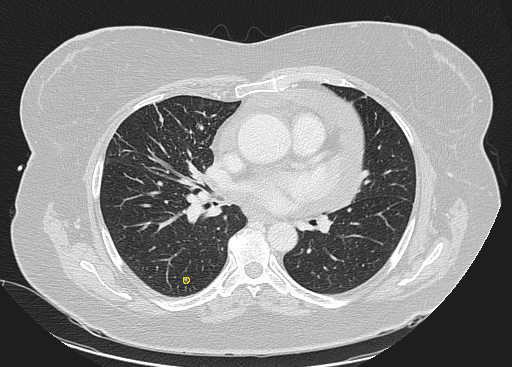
CT of the chest, transverse slice through the mid lungs, lung window (level -450, width 1500 HU).
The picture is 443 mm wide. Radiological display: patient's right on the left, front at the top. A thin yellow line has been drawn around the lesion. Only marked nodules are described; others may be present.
FINDINGS: There is a nodule in the right mid zone, posteriorly, measuring about 4 mm.
Impression: Nodule in the right mid zone, 4 mm.